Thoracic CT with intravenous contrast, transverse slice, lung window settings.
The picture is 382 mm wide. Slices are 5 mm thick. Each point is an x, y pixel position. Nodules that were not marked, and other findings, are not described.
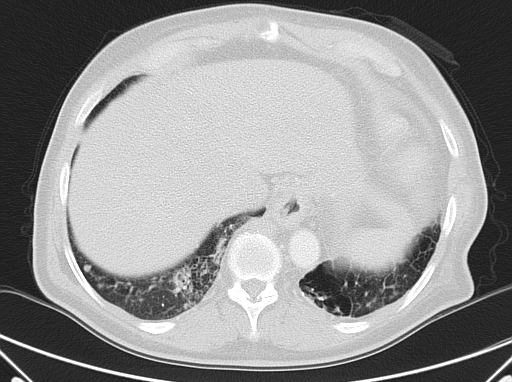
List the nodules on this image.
This slice shows three pulmonary nodules. (1) 7 mm nodule in the right lung, posteriorly, against the costal pleura, at (86, 268). (2) Nodule, 4 mm, in the right lung, posterior, close to the pleura, at (101, 286). (3) Nodule, 8 x 5 mm, in the right lung, posteriorly, at (177, 290).